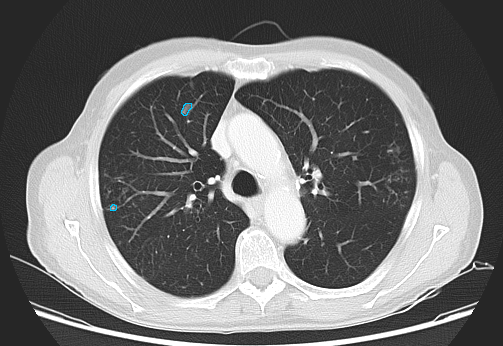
CT of the chest, axial image through the upper lungs, lung window settings.
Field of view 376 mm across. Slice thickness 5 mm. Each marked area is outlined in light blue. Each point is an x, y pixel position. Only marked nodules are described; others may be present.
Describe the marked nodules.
Two nodules are seen on this slice. (1) 4 mm nodule in the upper zone of the right lung, close to the pleura, at (113, 207). (2) 9 x 5 mm nodule in the right upper lung, anteriorly, away from the chest wall, at (187, 106).